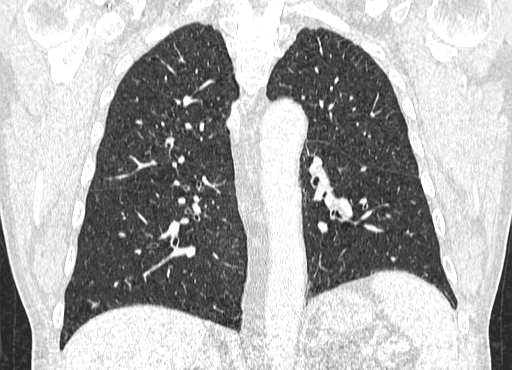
CT of the chest with intravenous contrast, coronal reconstruction, lung window (level -550, width 1400 HU).
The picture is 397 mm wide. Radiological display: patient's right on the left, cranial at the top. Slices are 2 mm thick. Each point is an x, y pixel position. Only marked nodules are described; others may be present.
{"findings": "This plane shows a lung nodule of about 5 mm in the left lung.", "position": "(363, 168).", "impression": "Lung nodule in the left lung, 4 mm in average diameter."}